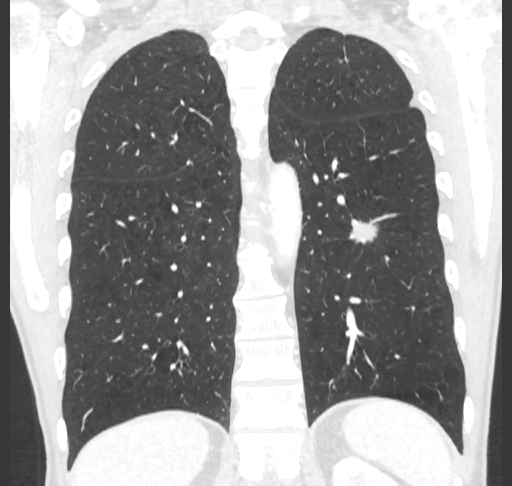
CT of the lungs, coronal reformatted image, lung window.
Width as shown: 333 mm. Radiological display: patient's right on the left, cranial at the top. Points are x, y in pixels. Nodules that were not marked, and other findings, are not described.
FINDINGS: This plane shows a solid nodule of about 20 x 16 mm in the mid zone of the left lung. It is of uniform soft-tissue density and hides the vessels within it. Position: (364, 232).
Summary: Left mid lung: solid nodule, 20 mm.